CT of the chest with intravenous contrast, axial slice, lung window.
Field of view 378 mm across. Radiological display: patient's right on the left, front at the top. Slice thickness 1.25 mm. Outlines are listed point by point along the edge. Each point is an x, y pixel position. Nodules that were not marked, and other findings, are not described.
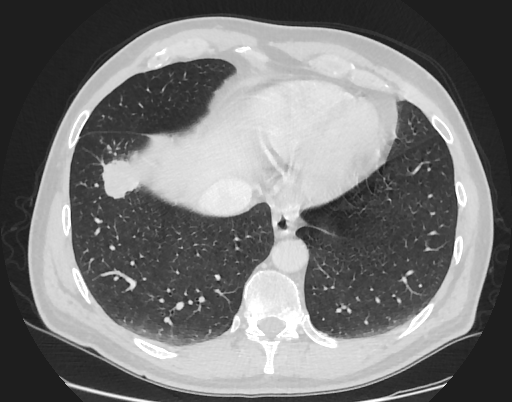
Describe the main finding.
Solid lung mass in the right lower lung, surrounded by aerated lung, about 33 by 30 mm.
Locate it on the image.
Outline: (123, 158) (108, 164) (102, 161) (104, 190) (114, 199) (124, 198) (126, 193) (134, 191) (141, 181) (138, 168).